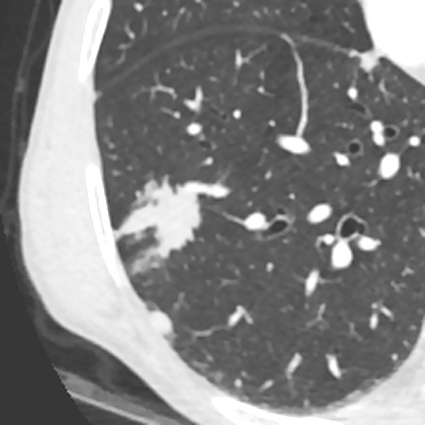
Thoracic CT, targeted axial image, lung window.
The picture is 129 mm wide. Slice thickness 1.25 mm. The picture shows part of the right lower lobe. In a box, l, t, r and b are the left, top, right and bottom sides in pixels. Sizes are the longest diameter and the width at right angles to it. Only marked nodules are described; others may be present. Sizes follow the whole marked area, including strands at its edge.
Description: At least two nodules are seen on this slice. (1) Pulmonary nodule, 0.8 x 0.6 cm, in the right lung, in contact with the chest wall pleura, within l=150, t=314, r=173, b=334. (2) Irregular nodule or cluster of touching nodules, 2.7 x 1.9 cm, in the right lower lobe, within l=119, t=188, r=200, b=257.
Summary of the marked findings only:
Multiple pulmonary nodules, up to 2.7 cm here.